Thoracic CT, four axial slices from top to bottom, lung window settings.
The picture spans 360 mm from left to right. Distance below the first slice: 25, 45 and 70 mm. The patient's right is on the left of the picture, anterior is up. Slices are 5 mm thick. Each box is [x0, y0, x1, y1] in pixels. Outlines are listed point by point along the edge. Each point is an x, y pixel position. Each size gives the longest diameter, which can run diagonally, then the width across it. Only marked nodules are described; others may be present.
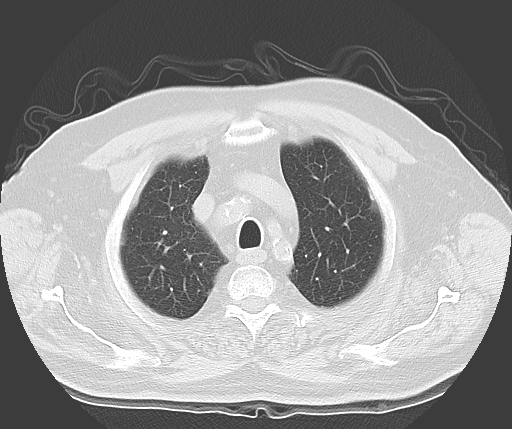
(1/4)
No nodule is marked on this slice.
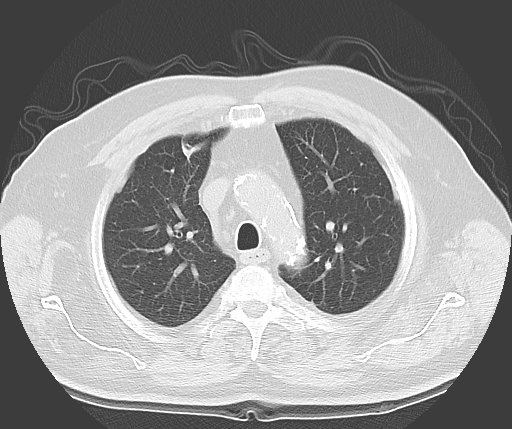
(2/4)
This slice shows a solid nodule of about 1.4 x 1.2 cm in the right upper lung, anteriorly. Its outline runs through 183,141 182,142 183,152 189,159 190,156 199,149 199,147 197,146 193,149 189,149 185,146.
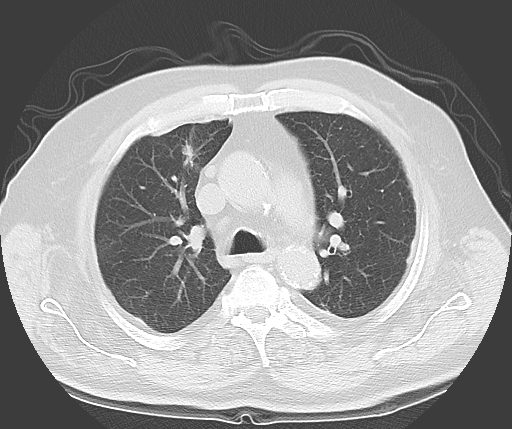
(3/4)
At this level it is about 1.1 x 0.7 cm. Its bounding box is [184, 145, 194, 160].
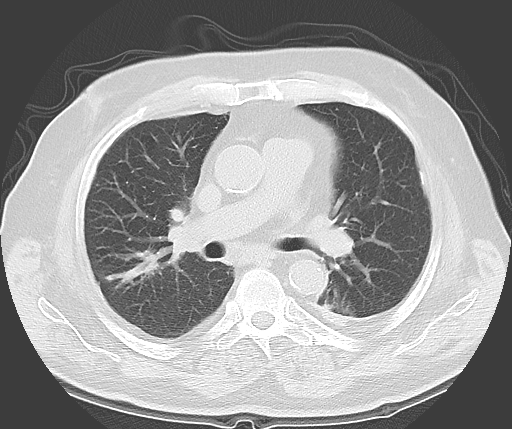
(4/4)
No marked nodule on this slice.
IMPRESSION: Solid nodule in the right upper zone, up to 1.4 cm on these images.